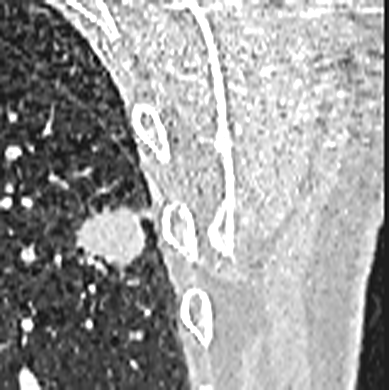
Thoracic CT, magnified coronal reformatted image, lung window settings.
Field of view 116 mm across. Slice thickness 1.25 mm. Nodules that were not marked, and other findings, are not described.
FINDINGS: A solid nodule is seen in the lung; it measures about 2.2 x 1.9 cm on this plane.
Conclusion: Solid nodule in the lung, 2.2 cm.